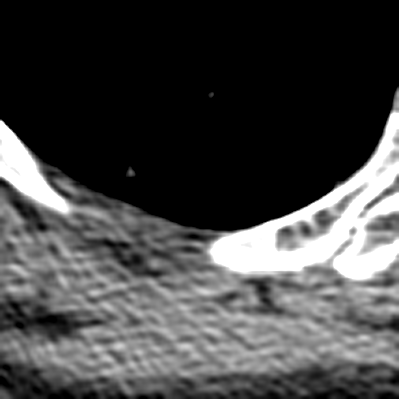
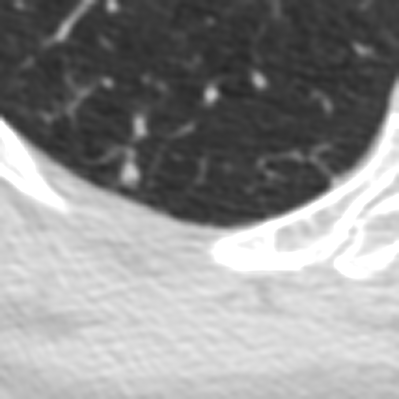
Chest CT, one nodule in several planes.
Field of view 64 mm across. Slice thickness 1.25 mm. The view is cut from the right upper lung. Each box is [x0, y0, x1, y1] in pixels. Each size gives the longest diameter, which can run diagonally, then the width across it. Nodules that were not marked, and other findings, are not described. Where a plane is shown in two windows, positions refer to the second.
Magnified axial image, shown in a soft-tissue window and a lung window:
This slice shows a nodule of about 0.4 x 0.3 cm in the upper zone of the right lung, subpleural. It lies about 2 mm from the chest wall pleura. Its bounding box is [123, 165, 141, 185].
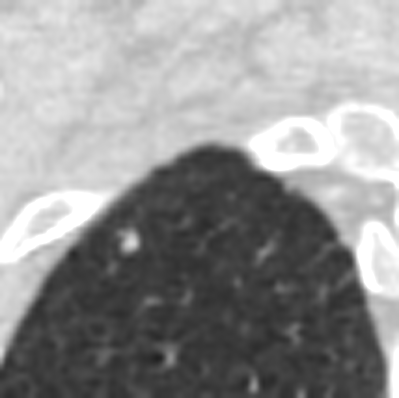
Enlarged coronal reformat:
A nodule is seen in the upper zone of the right lung; it measures about 0.3 x 0.3 cm on this plane. Position: [126, 230, 140, 248].
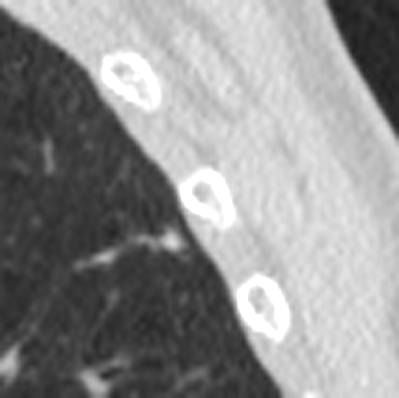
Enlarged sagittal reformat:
This plane shows a nodule of about 0.3 x 0.3 cm in the upper zone of the right lung. Its bounding box is [166, 230, 182, 248].
Summary: Nodule in the right upper lung. It is 0.4 x 0.3 cm at its widest and spans 3 mm craniocaudally.